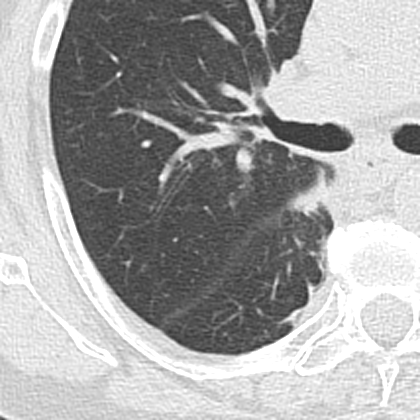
Thoracic CT, series of eight enlarged axial images, cranial to caudal, lung window.
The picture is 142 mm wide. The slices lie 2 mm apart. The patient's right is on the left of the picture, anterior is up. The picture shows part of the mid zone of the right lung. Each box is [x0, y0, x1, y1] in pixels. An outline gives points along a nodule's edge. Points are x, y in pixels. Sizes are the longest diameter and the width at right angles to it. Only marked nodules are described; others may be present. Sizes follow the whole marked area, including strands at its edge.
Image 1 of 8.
A solid pulmonary nodule is seen in the right mid zone; it measures about 1.7 x 1.0 cm on this slice. Location on the image: [292, 167, 325, 215].
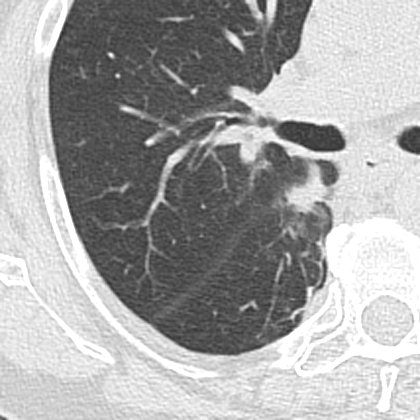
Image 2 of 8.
Solid pulmonary nodule in the right mid lung, about 1.8 x 1.5 cm. Position: [285, 163, 331, 213].
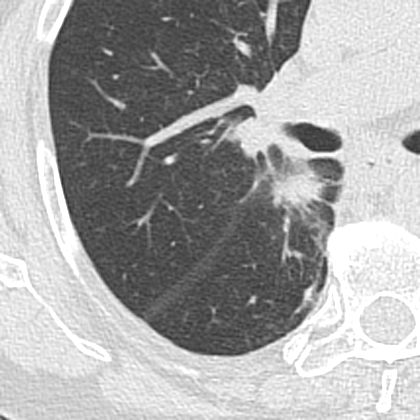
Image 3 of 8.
There is a solid pulmonary nodule in the right mid lung, against the mediastinum or hilum, measuring about 2.0 x 1.9 cm. It lies within [271, 163, 325, 219].
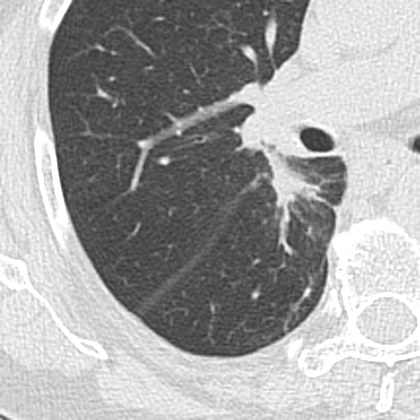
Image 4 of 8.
This slice shows a lobulated or irregular solid pulmonary nodule of about 2.5 x 1.5 cm in the right mid lung, against the mediastinum or hilum. Its edge follows 262,151 271,176 275,205 282,213 297,199 319,198 321,189 289,169 269,151.
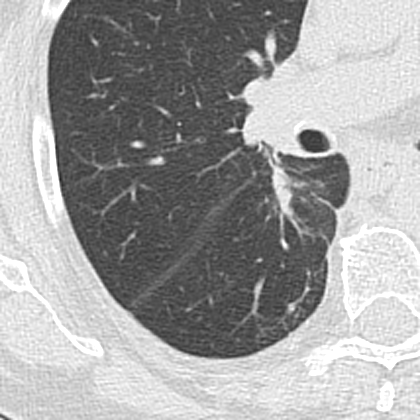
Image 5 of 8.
There is a solid pulmonary nodule in the right mid zone, measuring about 1.8 x 1.2 cm. Position: [271, 167, 308, 217].
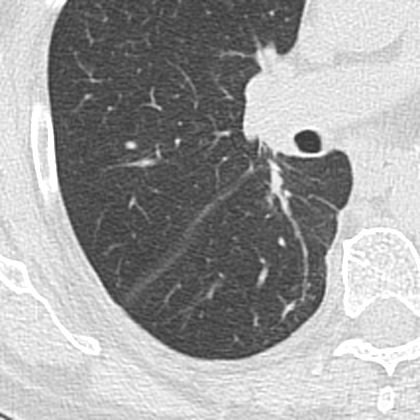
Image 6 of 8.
This slice shows a band-like opacity of about 1.9 x 0.5 cm in the right mid lung. Position: [271, 162, 289, 215].
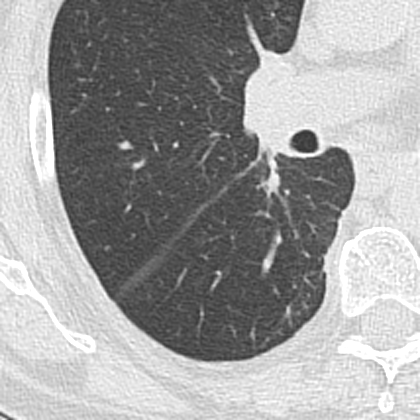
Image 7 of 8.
A solid pulmonary nodule is seen in the mid zone of the right lung; it measures about 1.2 x 0.5 cm on this slice. Its bounding box is [265, 159, 280, 195].
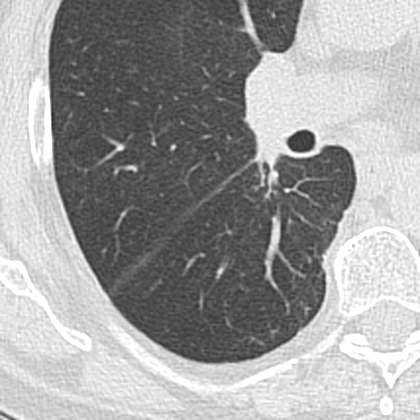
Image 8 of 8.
There is a solid pulmonary nodule in the right mid lung, measuring about 1.1 x 0.6 cm. Location on the image: [267, 153, 280, 183].
IMPRESSION: Solid pulmonary nodule in the mid zone of the right lung, up to 2.5 cm on these images.